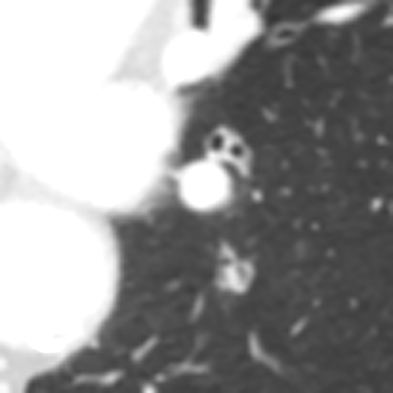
CT of the lungs, transverse slice, magnified, lung window.
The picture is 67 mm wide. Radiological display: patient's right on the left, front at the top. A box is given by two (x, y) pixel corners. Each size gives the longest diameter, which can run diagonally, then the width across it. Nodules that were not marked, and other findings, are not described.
- Findings: There is a solid nodule in the lung, measuring about 5 mm.
- Position: (221, 267)-(243, 293).